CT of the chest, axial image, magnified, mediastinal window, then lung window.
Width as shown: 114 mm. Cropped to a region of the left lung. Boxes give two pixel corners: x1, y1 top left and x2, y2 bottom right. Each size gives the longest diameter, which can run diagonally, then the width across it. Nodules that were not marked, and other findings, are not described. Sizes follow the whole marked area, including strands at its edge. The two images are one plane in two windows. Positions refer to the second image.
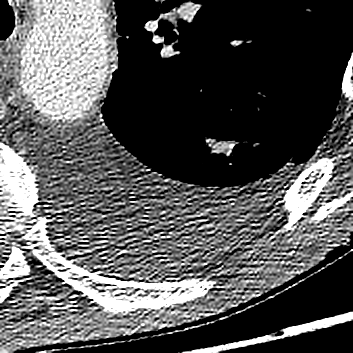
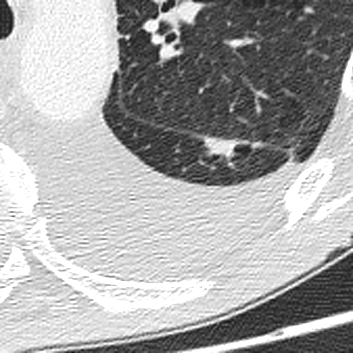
- Findings: A solid pulmonary nodule is seen in the left lung, peripheral; it measures about 2.0 x 0.7 cm on this slice.
- Position: Its bounding box is x1=203 y1=136 x2=264 y2=158.